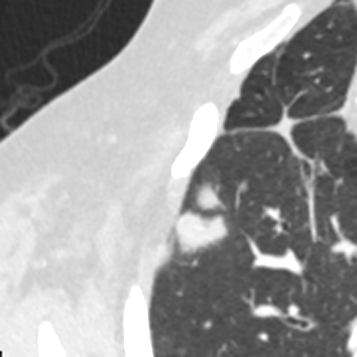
Chest CT, transverse slice, magnified, lung window.
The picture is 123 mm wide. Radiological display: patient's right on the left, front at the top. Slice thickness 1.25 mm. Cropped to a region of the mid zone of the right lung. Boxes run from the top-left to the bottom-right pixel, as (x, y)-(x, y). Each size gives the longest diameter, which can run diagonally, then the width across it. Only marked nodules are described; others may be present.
Description: This slice shows two pulmonary nodules. (1) Solid nodule, 19 x 16 mm, in the right mid zone, within (175, 212)-(229, 255). (2) Solid nodule, 11 x 10 mm, in the right mid zone, within (194, 182)-(224, 211).
IMPRESSION: Two pulmonary nodules, the largest 19 mm on this slice.